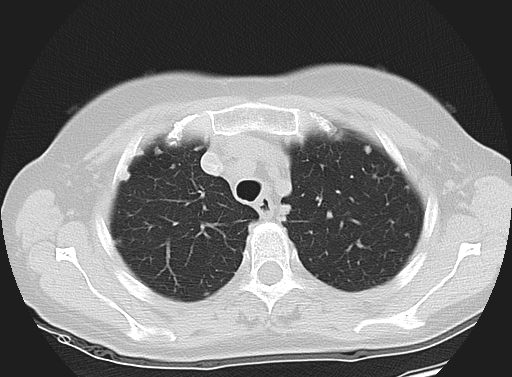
CT of the chest, axial image, lung window (level -450, width 1500 HU).
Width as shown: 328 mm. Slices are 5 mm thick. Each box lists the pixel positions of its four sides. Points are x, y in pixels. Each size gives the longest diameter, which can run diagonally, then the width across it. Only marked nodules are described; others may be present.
FINDINGS: Eight nodules are seen on this slice. (1) 0.6 x 0.4 cm nodule in the right upper lung, anteriorly, within left=123, top=172, right=130, bottom=181. (2) Nodule, 0.6 x 0.5 cm, in the right upper lung, anterior, subpleural, within left=155, top=146, right=163, bottom=156. (3) 0.4 x 0.3 cm nodule in the upper zone of the right lung, anteriorly, within left=170, top=164, right=176, bottom=168. (4) Nodule, 0.4 x 0.2 cm, in the upper zone of the right lung, posteriorly, abutting the pleura, at (207, 293). (5) Nodule, 0.7 x 0.4 cm, in the upper zone of the left lung, anterior, close to the pleura, at (368, 148). (6) 0.4 x 0.4 cm nodule in the left upper lung, anterior, against the costal pleura, at (398, 170). (7) 0.4 x 0.2 cm nodule in the left upper zone, within left=404, top=185, right=410, bottom=188. (8) 0.4 x 0.4 cm nodule in the upper zone of the left lung, peripheral, at (406, 235).
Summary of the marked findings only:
Eight pulmonary nodules in both lungs, the largest 0.7 cm on this slice.